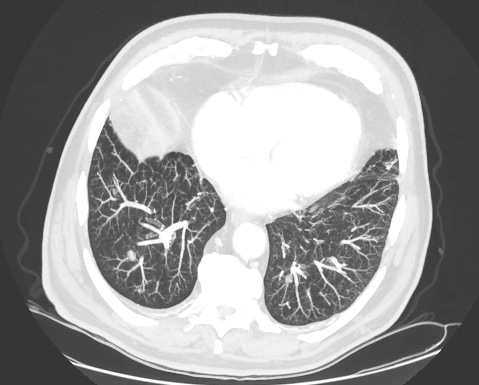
Thoracic CT with intravenous contrast, axial maximum intensity projection, 11 mm slab, lung window (level -600, width 1500 HU).
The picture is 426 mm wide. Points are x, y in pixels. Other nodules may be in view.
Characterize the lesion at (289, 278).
Solid nodule in the left lower lobe, posterior, about 9 by 7 mm.
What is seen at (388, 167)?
Nodule in the left lower lung, anteriorly, about 7 by 4 mm.
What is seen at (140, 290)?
Nodule in the lower zone of the right lung, posteriorly, about 6 mm.